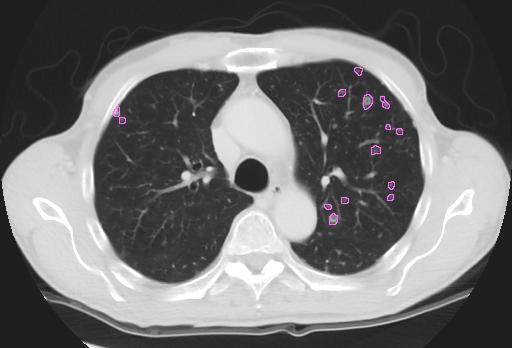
Chest CT, axial image, lung window (level -450, width 1500 HU).
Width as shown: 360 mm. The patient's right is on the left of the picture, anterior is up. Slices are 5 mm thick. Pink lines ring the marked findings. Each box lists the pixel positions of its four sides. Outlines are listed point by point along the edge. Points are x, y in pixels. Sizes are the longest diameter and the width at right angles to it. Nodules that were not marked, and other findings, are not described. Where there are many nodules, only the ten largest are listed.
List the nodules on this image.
This slice shows many nodules. (1) 6 x 3 mm nodule in the right upper zone, anterior, abutting the pleura, at (116, 113). (2) 4 mm nodule in the upper zone of the right lung, anterior, close to the pleura, at (122, 120). (3) 7 x 5 mm nodule in the left upper zone, posterior, surrounded by aerated lung, within left=330, top=214, right=336, bottom=223. (4) Nodule, 5 mm, in the left upper zone, anterior, away from the chest wall, at (342, 92). (5) Nodule, 4 mm, in the upper zone of the left lung, away from the chest wall, at (344, 200). (6) 5 mm nodule in the left upper lung, anteriorly, in contact with the chest wall pleura, within left=355, top=68, right=361, bottom=74. (7) 10 x 6 mm nodule in the left upper lung, anterior, within left=364, top=95, right=371, bottom=108. (8) Nodule, 6 mm, in the upper zone of the left lung, away from the chest wall, within left=372, top=146, right=379, bottom=153. (9) 4 mm irregular nodule or cluster of touching nodules in the left upper lung, anteriorly, close to the pleura, outline (381, 97) (381, 99) (385, 102) (383, 103) (383, 105) (387, 107) (388, 105) (383, 100) (383, 97). (10) 4 mm nodule in the left upper zone, surrounded by aerated lung, at (391, 185).